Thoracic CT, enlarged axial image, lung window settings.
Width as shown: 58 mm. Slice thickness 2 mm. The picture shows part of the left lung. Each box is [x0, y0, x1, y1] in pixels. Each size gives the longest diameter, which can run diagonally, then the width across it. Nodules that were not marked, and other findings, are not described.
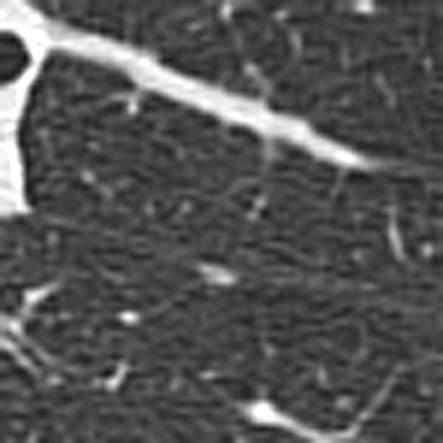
- Findings: A lung nodule is seen in the left lung; it measures about 5 by 3 mm on this slice.
- Position: Its bounding box is [201, 266, 239, 283].